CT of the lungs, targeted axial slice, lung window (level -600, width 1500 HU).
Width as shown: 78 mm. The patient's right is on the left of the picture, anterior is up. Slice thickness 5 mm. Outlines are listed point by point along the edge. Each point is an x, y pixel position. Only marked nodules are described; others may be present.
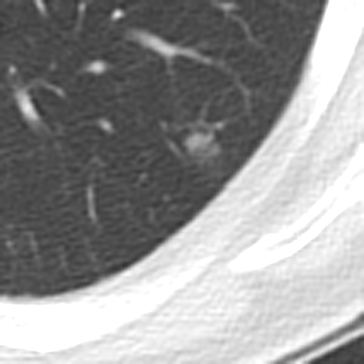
- Findings: Nodule in the lung, about 8 mm.
- Position: Its outline runs through 187,142 187,153 195,162 220,157 220,144 211,136 196,136.